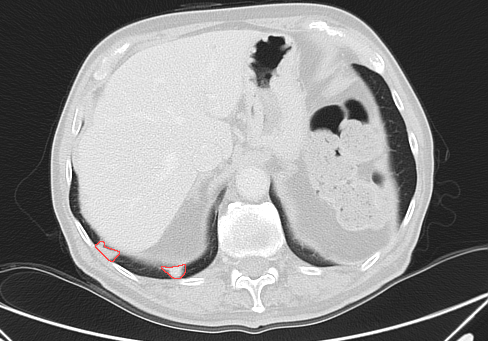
Thoracic CT, axial image, lung window (level -450, width 1500 HU).
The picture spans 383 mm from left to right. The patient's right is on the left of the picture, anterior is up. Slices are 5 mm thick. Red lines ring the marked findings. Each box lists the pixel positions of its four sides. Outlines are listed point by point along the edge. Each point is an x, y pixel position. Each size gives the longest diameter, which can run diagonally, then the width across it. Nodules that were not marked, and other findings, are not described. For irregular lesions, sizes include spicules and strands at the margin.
Findings: This slice shows at least two nodules. (1) Cluster of touching nodules or irregular nodule, 1.9 x 1.1 cm, in the lower zone of the right lung, posterior, in contact with the chest wall pleura, outline (96, 245) (111, 260) (118, 253) (116, 251) (105, 248) (103, 246) (102, 242) (100, 242). (2) 1.8 x 1.1 cm nodule in the right lower lung, posteriorly, within left=162, top=265, right=184, bottom=277.
Summary: Multiple pulmonary nodules in the right lung, up to 1.9 cm here.